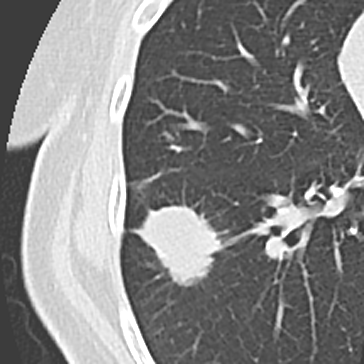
CT of the chest, axial slice, magnified, lung window.
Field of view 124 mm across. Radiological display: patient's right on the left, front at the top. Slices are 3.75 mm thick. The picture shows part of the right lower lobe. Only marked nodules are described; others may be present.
- Findings: Solid mass in the right lower lobe, subpleural, about 30 by 27 mm.
- Appearance: It is dense throughout, with no ground-glass part.